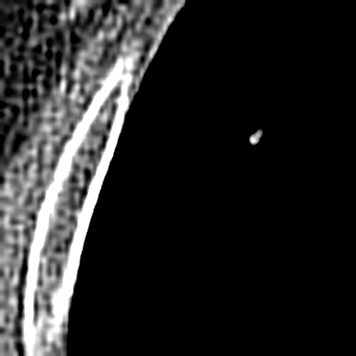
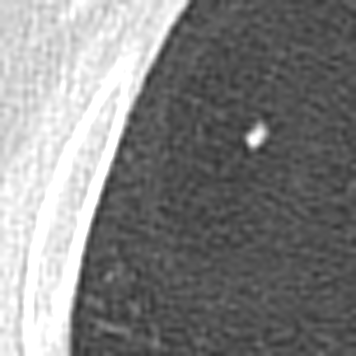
Thoracic CT, multiplanar views of a nodule.
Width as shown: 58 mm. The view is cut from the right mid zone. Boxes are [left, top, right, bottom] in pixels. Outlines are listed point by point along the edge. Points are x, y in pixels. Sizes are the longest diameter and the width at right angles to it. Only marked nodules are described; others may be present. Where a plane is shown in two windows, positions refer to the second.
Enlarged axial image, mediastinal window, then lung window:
There is a nodule in the right mid zone, away from the chest wall, measuring about 5 mm. Its edge follows 263,117 244,138 251,149 270,138 271,126.
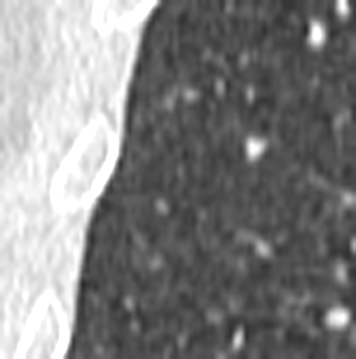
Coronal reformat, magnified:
A nodule is seen in the right mid lung; it measures about 4 mm on this plane. Location on the image: [245, 140, 269, 157].
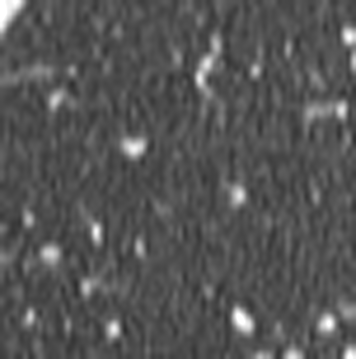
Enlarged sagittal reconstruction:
Nodule in the right mid zone, about 5 by 3 mm. Its bounding box is [121, 140, 147, 157].
Summary: Nodule in the right mid lung. It is 5 mm at its widest and spans 3 mm craniocaudally.